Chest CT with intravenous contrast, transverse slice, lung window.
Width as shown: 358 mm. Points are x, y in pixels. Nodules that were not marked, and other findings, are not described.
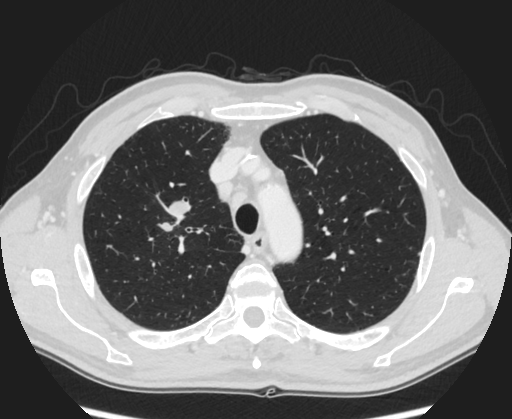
On this image: Solid pulmonary nodule in the right upper lobe, about 15 x 10 mm. It is larger on the slices below. Location on the image: (181, 208).